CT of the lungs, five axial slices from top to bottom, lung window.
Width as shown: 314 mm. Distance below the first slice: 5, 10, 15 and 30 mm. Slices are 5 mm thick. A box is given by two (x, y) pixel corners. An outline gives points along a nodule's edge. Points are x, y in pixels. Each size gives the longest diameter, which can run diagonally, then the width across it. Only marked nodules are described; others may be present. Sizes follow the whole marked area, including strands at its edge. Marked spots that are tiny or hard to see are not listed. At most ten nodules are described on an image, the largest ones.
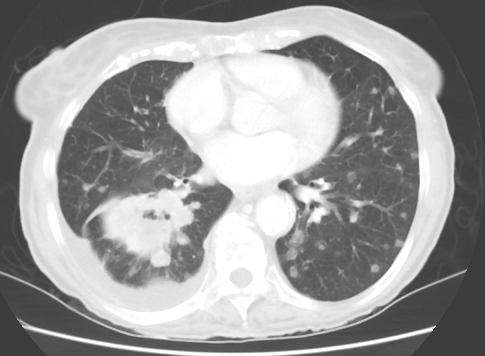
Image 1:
Numerous pulmonary lesions are seen on this slice. (1) Nodule, 8 by 5 mm, in the lower zone of the right lung, surrounded by aerated lung, within (98, 185)-(108, 193). (2) 8 by 5 mm nodule in the right lung, posteriorly, subpleural, within (128, 266)-(138, 275). (3) 68 by 52 mm solid mass in the lower zone of the right lung, posteriorly, in contact with the chest wall pleura, outline (184, 190) (164, 188) (110, 200) (99, 212) (101, 235) (147, 264) (167, 265) (171, 244) (189, 242) (182, 228) (193, 222) (192, 211) (200, 207) (199, 202) (183, 205) (188, 196). (4) 32 by 10 mm elongated, band-like lesion in the lower zone of the right lung, posterior, outline (190, 274) (186, 272) (182, 279) (179, 281) (172, 280) (168, 277) (153, 278) (146, 282) (143, 286) (151, 290) (169, 289) (179, 284) (181, 280) (186, 280) (190, 276). (5) 22 by 11 mm nodule in the left lung, posteriorly, outline (301, 230) (297, 230) (286, 242) (286, 245) (289, 248) (285, 253) (285, 257) (288, 260) (297, 259) (298, 252) (296, 248) (304, 241) (304, 234). (6) Nodule, 9 by 7 mm, in the left lung, posteriorly, close to the pleura, within (290, 266)-(299, 278). (7) Nodule, 9 by 5 mm, in the left lung, away from the chest wall, within (350, 212)-(359, 223). (8) 7 mm nodule in the left lung, posterior, peripheral, within (370, 265)-(379, 273). (9) 7 by 4 mm nodule in the left lung, anterior, within (386, 87)-(394, 96). (10) 5 mm nodule in the left lung, in contact with the chest wall pleura, within (410, 152)-(417, 159).
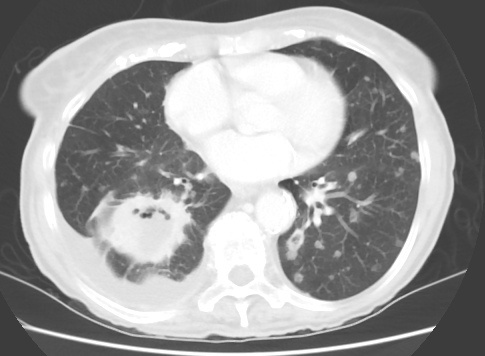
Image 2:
This slice shows many lesions. (1) 71 by 52 mm solid mass in the lower zone of the right lung, posterior, against the costal pleura, outline (192, 183) (179, 197) (168, 188) (157, 197) (137, 189) (101, 212) (97, 235) (130, 261) (164, 265) (188, 239) (192, 216) (183, 200) (189, 191) (193, 198) (195, 191) (188, 190). (2) Nodule, 23 by 11 mm, in the left lung, posterior, outline (303, 229) (296, 230) (286, 242) (287, 248) (289, 249) (285, 255) (286, 259) (293, 260) (297, 255) (296, 251) (306, 239) (306, 234). (3) Nodule, 8 by 6 mm, in the left lung, posteriorly, within (291, 273)-(303, 282). (4) Nodule, 6 mm, in the left lung, posterior, away from the chest wall, within (314, 240)-(322, 249). (5) Irregular nodule or cluster of touching nodules, 7 mm, in the left lung, away from the chest wall, outline (349, 172) (348, 180) (355, 181) (358, 184) (357, 187) (359, 189) (361, 184) (357, 183) (354, 180) (356, 178) (355, 173). (6) 10 by 7 mm nodule in the left lung, surrounded by aerated lung, within (349, 208)-(357, 222). (7) 6 mm nodule in the left lung, posteriorly, in contact with the chest wall pleura, within (395, 239)-(402, 247). (8) Nodule, 9 by 5 mm, in the left lung, within (394, 167)-(404, 177). (9) 5 mm nodule in the lower zone of the left lung, subpleural, within (400, 125)-(406, 132). (10) Nodule, 8 by 5 mm, in the left lung, against the costal pleura, within (411, 152)-(419, 161).
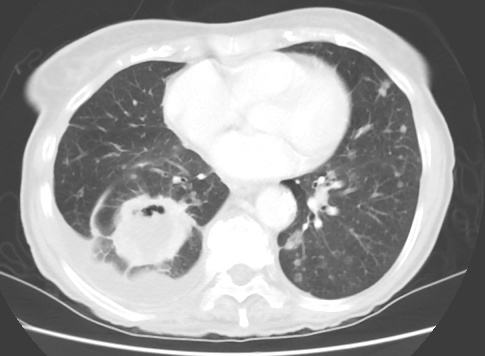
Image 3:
This slice shows many lesions. (1) Nodule, 5 mm, in the right lower zone, surrounded by aerated lung, within (130, 173)-(137, 179). (2) Solid mass, 57 by 49 mm, in the right lower zone, posterior, against the costal pleura, outline (128, 197) (118, 207) (110, 229) (115, 251) (128, 265) (170, 260) (193, 229) (193, 222) (184, 212) (188, 203) (163, 195). (3) 16 by 8 mm nodule in the left lung, posteriorly, outline (301, 232) (297, 231) (286, 244) (286, 250) (290, 251) (290, 249) (297, 248) (303, 242) (303, 236) (300, 234). (4) Nodule, 5 mm, in the left lung, posteriorly, within (293, 260)-(300, 267). (5) 6 mm nodule in the left lung, posterior, within (293, 273)-(301, 281). (6) 6 mm nodule in the left lower lung, within (327, 170)-(335, 179). (7) Nodule, 8 by 6 mm, in the lower zone of the left lung, within (347, 151)-(356, 159). (8) Nodule, 11 by 6 mm, in the left lower zone, anteriorly, within (378, 81)-(390, 96). (9) 4 mm nodule in the left lower zone, at (400, 184). (10) 7 by 5 mm nodule in the lower zone of the left lung, close to the pleura, within (399, 124)-(405, 134).
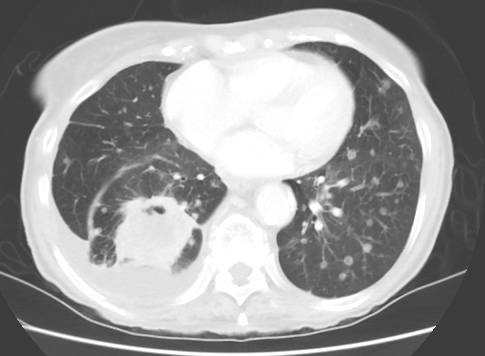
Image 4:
This slice shows many lesions. (1) 6 mm nodule in the right lower zone, posterior, subpleural, within (94, 227)-(102, 236). (2) 62 by 55 mm solid mass in the right lower lung, posterior, abutting the pleura, outline (197, 215) (187, 216) (183, 212) (187, 203) (179, 204) (166, 196) (124, 201) (119, 205) (120, 220) (112, 236) (114, 260) (171, 272) (184, 246) (194, 245) (191, 229). (3) 6 mm nodule in the lower zone of the left lung, posteriorly, subpleural, within (337, 272)-(347, 279). (4) 7 mm nodule in the left lower lung, posterior, away from the chest wall, within (345, 257)-(355, 266). (5) 8 mm nodule in the lower zone of the left lung, within (347, 150)-(355, 160). (6) Irregular nodule or cluster of touching nodules, 8 by 5 mm, in the left lower lung, posterior, peripheral, within (360, 259)-(366, 270). (7) 8 by 5 mm cluster of touching nodules or irregular nodule in the lower zone of the left lung, posteriorly, surrounded by aerated lung, within (364, 243)-(372, 254). (8) Nodule, 7 mm, in the left lower lung, away from the chest wall, within (371, 175)-(380, 184). (9) 11 by 7 mm irregular nodule or cluster of touching nodules in the left lower lung, anteriorly, within (379, 79)-(390, 94). (10) Nodule, 5 mm, in the left lower zone, away from the chest wall, within (381, 208)-(387, 215).
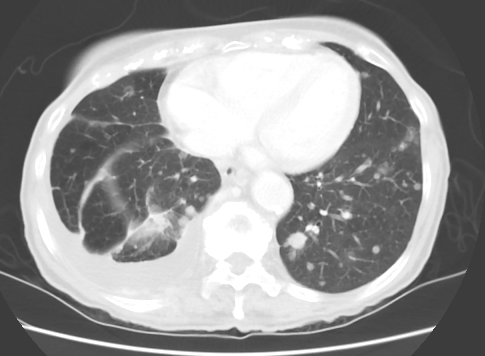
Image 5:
Numerous pulmonary lesions are seen on this slice. (1) 7 mm nodule in the right basal lung, anteriorly, peripheral, within (126, 86)-(134, 96). (2) Group of merging nodules or irregular mass, 42 by 26 mm, in the lower zone of the right lung, posterior, outline (152, 186) (145, 196) (148, 215) (141, 224) (131, 222) (128, 227) (126, 241) (132, 247) (143, 238) (157, 234) (171, 224) (171, 212) (150, 203) (150, 193) (154, 192). (3) Nodule, 5 mm, in the right basal lung, away from the chest wall, within (189, 176)-(197, 183). (4) Cluster of touching nodules or irregular nodule, 20 by 12 mm, posteriorly, outline (303, 232) (295, 231) (291, 233) (288, 240) (283, 246) (284, 248) (292, 249) (288, 255) (288, 258) (291, 260) (295, 255) (296, 250) (301, 247) (305, 242) (306, 237). (5) 7 by 5 mm nodule in the left lower lung, posteriorly, close to the pleura, within (306, 262)-(314, 271). (6) 5 mm nodule in the lower zone of the left lung, at (363, 155). (7) 6 mm nodule in the left lower lung, posterior, within (373, 244)-(380, 253). (8) Nodule, 14 by 8 mm, in the left lower zone, outline (388, 161) (384, 160) (379, 165) (376, 171) (376, 178) (380, 177) (381, 175) (385, 175) (390, 171) (390, 163). (9) 6 by 4 mm nodule in the lower zone of the left lung, within (398, 142)-(405, 149). (10) Nodule, 6 mm, in the lower zone of the left lung, against the costal pleura, within (414, 182)-(420, 191).
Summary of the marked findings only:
These slices show multiple lesions in both lungs.